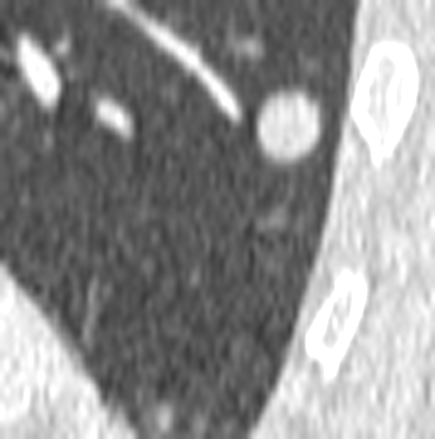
Thoracic CT, magnified sagittal reformat, lung window settings.
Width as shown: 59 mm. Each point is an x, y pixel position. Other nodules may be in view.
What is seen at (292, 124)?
Solid nodule, about 12 by 10 mm. It is dense throughout, with no ground-glass part.